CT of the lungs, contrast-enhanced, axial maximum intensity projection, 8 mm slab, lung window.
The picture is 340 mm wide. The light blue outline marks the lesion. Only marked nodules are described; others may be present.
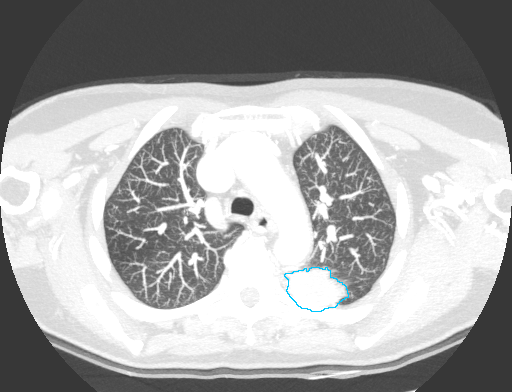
A solid mass is seen in the upper zone of the left lung, posterior; it measures about 44 x 30 mm on this projection.